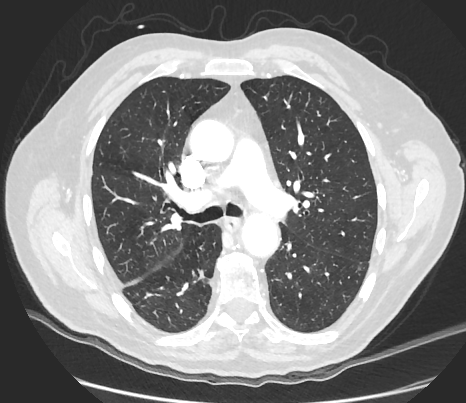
CT of the chest, contrast-enhanced, transverse slice, lung window.
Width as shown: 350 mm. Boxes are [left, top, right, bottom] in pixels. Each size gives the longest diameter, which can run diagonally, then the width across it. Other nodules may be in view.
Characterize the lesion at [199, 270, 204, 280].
Solid lung nodule in the right lung, posterior, about 8 by 5 mm.